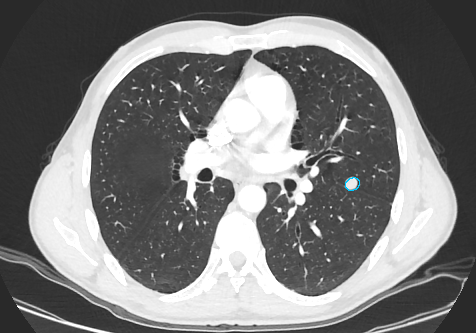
Thoracic CT with intravenous contrast, axial slice, lung window settings.
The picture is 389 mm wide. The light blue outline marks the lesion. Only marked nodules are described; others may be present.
A solid lung nodule is seen in the mid zone of the left lung, surrounded by aerated lung; it measures about 1.1 x 0.9 cm on this slice.